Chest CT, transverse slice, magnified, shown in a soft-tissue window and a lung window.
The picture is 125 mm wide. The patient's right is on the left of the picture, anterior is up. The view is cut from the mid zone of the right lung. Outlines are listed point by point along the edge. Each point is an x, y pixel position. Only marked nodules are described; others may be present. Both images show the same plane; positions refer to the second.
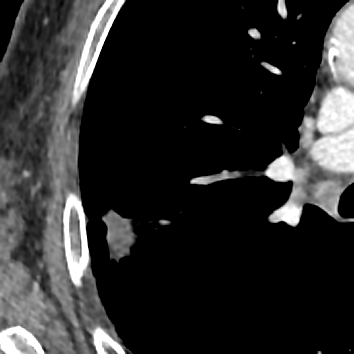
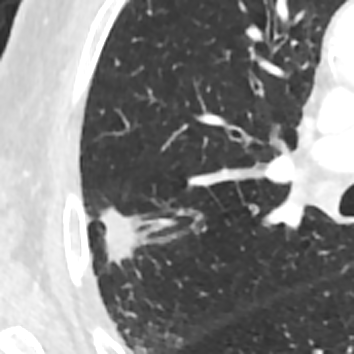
Description: This slice shows a solid nodule of about 20 x 14 mm in the mid zone of the right lung, peripheral. It lies about 4 mm from the chest wall pleura. Its outline runs through 110,208 102,218 107,225 105,235 107,258 114,264 132,256 133,249 143,243 143,237 140,232 141,223 136,216 124,218.
IMPRESSION: Mid zone of the right lung: solid nodule, 20 mm.